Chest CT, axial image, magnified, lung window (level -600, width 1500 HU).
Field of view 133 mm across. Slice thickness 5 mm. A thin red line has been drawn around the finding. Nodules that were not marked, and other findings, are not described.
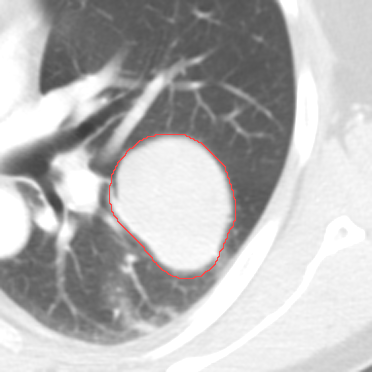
FINDINGS: Solid mass in the lung, about 52 x 42 mm.
Conclusion: 52 mm solid mass in the lung.